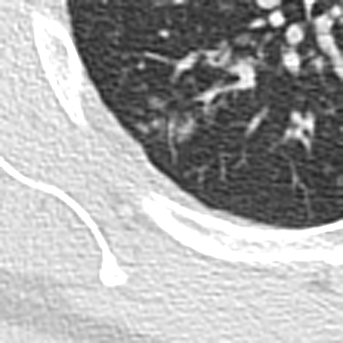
Thoracic CT, enlarged transverse slice, lung window settings.
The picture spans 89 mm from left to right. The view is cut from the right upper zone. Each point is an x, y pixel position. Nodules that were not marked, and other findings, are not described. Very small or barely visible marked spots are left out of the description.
{"findings": "At least four nodules are seen on this slice. (1) Pulmonary nodule, 7 x 4 mm, in the right lung, close to the pleura, at (148, 129). (2) Pulmonary nodule, 5 mm, in the right lung, subpleural, at (155, 104). (3) 7 x 4 mm pulmonary nodule in the upper zone of the right lung, at (188, 128). (4) 5 mm pulmonary nodule in the right lung, at (323, 26)."}